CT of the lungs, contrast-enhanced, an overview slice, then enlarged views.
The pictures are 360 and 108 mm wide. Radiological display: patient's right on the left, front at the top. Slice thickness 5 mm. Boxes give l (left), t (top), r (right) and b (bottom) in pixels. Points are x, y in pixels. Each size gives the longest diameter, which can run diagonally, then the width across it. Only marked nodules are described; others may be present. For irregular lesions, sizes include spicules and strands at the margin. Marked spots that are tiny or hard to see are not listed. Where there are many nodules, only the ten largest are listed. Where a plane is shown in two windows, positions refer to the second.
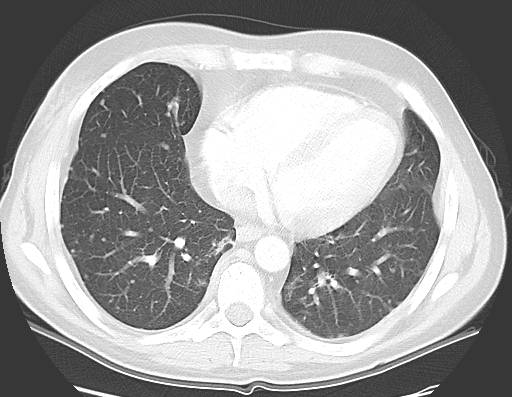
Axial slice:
This slice shows many nodules. (1) Nodule, 0.3 x 0.3 cm, in the right lower zone, in contact with the chest wall pleura, at (62, 224). (2) 0.5 x 0.4 cm nodule in the lower zone of the right lung, posterior, at (87, 276). (3) Nodule, 0.4 x 0.3 cm, in the right lower zone, away from the chest wall, at (92, 236). (4) Nodule, 0.5 x 0.4 cm, in the right lower lung, anterior, close to the pleura, at (103, 102). (5) Nodule, 0.5 x 0.4 cm, in the right lower zone, anteriorly, within l=99, t=133, r=106, b=137. (6) Nodule, 0.5 x 0.4 cm, in the lower zone of the right lung, away from the chest wall, at (150, 229). (7) 0.6 x 0.4 cm nodule in the right lower zone, away from the chest wall, within l=162, t=143, r=168, b=149. (8) Irregular nodule or cluster of touching nodules, 2.2 x 1.2 cm, in the right lung, anterior, within l=167, t=96, r=184, b=127. (9) 0.4 x 0.3 cm nodule in the lower zone of the left lung, posterior, peripheral, at (389, 301). (10) 0.4 x 0.3 cm nodule in the left lower lung, surrounded by aerated lung, at (393, 271).
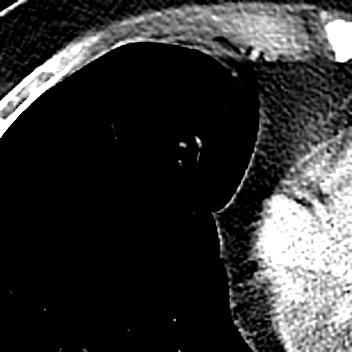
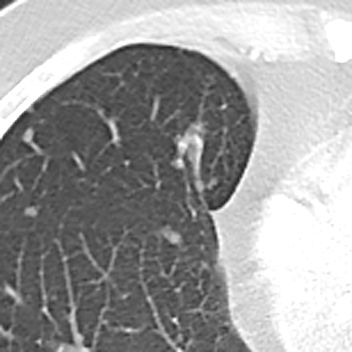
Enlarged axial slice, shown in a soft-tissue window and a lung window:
At least four nodules are seen on this slice. (1) Nodule, 0.5 x 0.4 cm, in the right lung, close to the pleura, within l=24, t=127, r=36, b=143. (2) Nodule, 0.5 x 0.4 cm, in the right lung, within l=21, t=206, r=38, b=216. (3) 0.6 x 0.4 cm nodule in the right lung, away from the chest wall, within l=165, t=229, r=180, b=243. (4) Irregular nodule or cluster of touching nodules, 2.2 x 1.2 cm, in the right lung, within l=176, t=121, r=216, b=193.
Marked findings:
Multiple pulmonary nodules in both lungs.